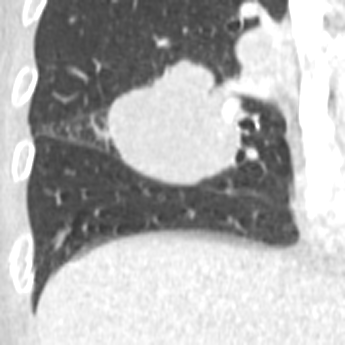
CT of the lungs, coronal reformat, magnified, lung window.
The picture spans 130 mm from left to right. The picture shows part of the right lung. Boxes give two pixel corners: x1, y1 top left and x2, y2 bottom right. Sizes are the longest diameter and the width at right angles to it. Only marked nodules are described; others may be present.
Findings: This plane shows a solid mass of about 52 x 49 mm in the right lung. It is dense throughout, with no ground-glass part. Position: x1=107 y1=58 x2=242 y2=185.